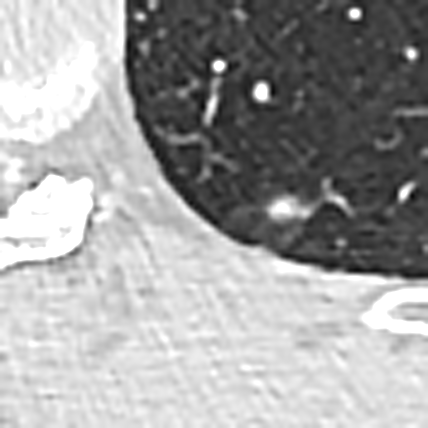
CT of the chest, enlarged axial image, lung window settings.
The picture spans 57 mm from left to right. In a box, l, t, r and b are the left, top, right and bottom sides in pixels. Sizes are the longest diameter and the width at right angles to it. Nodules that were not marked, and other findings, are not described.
- Findings: Solid nodule in the lung, about 0.6 x 0.3 cm. It is larger on the slices above.
- Position: It lies within l=266, t=202, r=314, b=220.